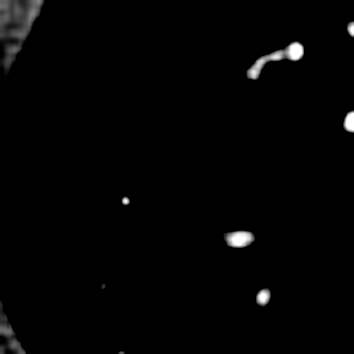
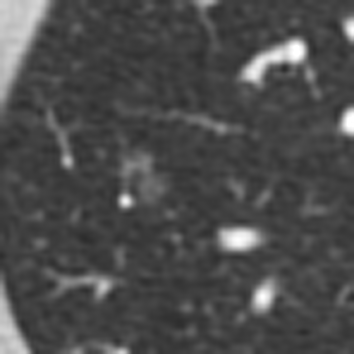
CT of the chest, magnified transverse slice, shown in a soft-tissue window and a lung window.
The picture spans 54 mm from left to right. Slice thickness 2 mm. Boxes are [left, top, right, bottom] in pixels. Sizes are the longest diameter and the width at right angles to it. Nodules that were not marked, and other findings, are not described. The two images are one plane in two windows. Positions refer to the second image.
There is a subsolid nodule in the lung, surrounded by aerated lung, measuring about 0.6 x 0.4 cm. Most of it is hazy, with vessels visible through it. Position: [140, 158, 165, 200].